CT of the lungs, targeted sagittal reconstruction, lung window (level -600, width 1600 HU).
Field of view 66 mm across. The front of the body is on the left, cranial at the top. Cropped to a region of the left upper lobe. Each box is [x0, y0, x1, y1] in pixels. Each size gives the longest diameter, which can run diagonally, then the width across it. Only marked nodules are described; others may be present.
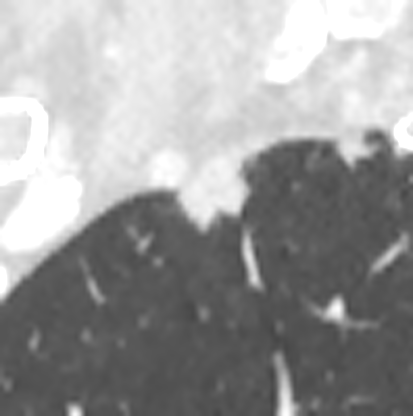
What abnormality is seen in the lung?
Solid nodule in the left upper lobe, about 1.2 x 0.9 cm.
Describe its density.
It is dense throughout, with no ground-glass part.
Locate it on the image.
Its bounding box is [183, 164, 246, 220].